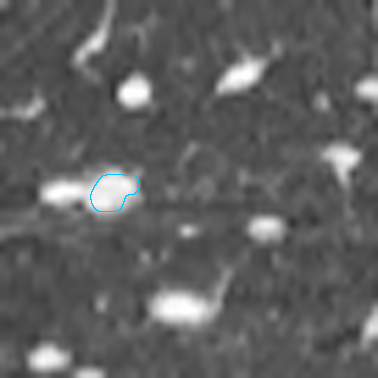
CT of the lungs, enlarged sagittal reformatted image, lung window settings.
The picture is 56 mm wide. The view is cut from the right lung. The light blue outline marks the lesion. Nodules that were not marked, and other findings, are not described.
FINDINGS: There is an oval solid nodule in the right lung, measuring about 7 by 5 mm.